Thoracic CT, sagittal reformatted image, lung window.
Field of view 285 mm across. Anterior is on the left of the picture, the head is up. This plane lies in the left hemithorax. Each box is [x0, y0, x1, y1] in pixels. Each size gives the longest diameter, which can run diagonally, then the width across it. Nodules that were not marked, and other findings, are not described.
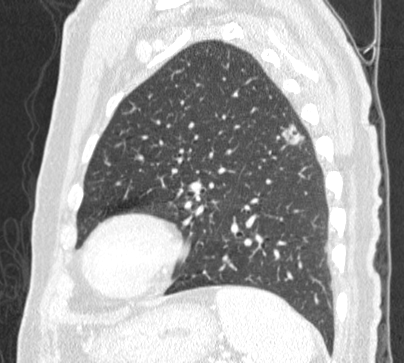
Description: There is a solid nodule in the left lung, posteriorly, measuring about 17 x 12 mm. It is dense throughout, with no ground-glass part. Position: [283, 128, 304, 145].